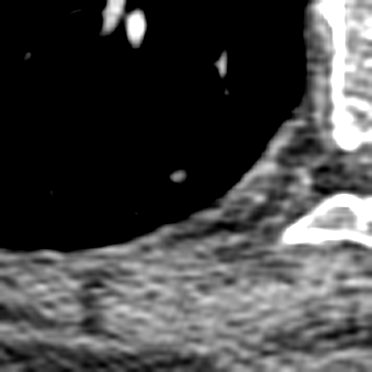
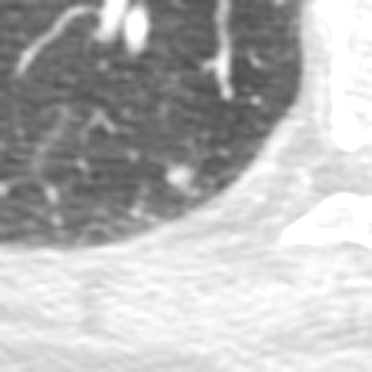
CT of the lungs, enlarged axial image, shown in a soft-tissue window and a lung window.
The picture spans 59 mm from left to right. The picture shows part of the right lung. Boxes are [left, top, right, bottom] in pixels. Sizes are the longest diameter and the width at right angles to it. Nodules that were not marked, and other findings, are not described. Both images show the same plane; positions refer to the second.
Description: A nodule is seen in the right lung, close to the pleura; it measures about 5 mm on this slice. Position: [167, 163, 200, 191].
Conclusion: Nodule in the right lung, mean diameter 5 mm.